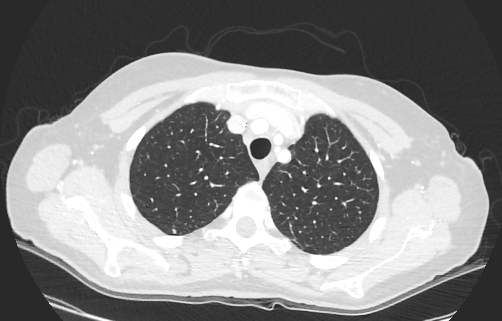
Chest CT, contrast-enhanced, transverse slice, lung window.
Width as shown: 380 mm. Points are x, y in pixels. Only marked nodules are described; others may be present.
There are two pulmonary nodules on this slice. (1) 0.5 x 0.3 cm nodule in the right upper zone, posteriorly, abutting the pleura, at (174, 231). (2) 0.3 x 0.3 cm nodule in the upper zone of the left lung, close to the pleura, at (360, 212).